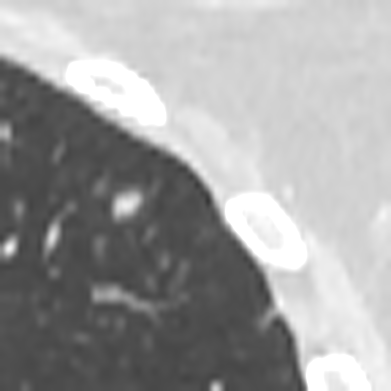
Chest CT, enlarged coronal reformatted image, lung window settings.
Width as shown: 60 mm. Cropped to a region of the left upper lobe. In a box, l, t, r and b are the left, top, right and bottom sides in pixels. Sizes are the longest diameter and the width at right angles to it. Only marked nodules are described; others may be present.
Pulmonary nodule in the left upper lobe, about 6 mm. Location on the image: l=110, t=187, r=147, b=219.